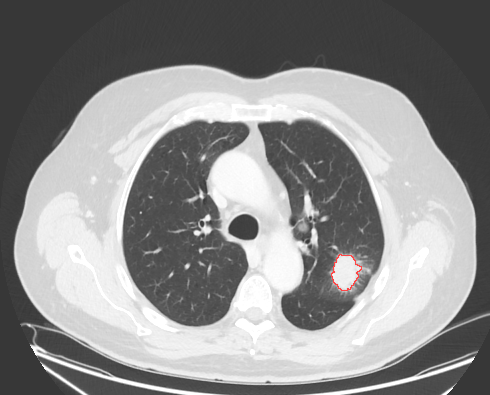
CT of the lungs, transverse slice, lung window settings.
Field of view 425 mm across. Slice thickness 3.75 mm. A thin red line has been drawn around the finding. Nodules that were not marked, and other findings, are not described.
Description: A solid mass is seen in the left upper lung, close to the pleura; it measures about 3.0 x 2.6 cm on this slice.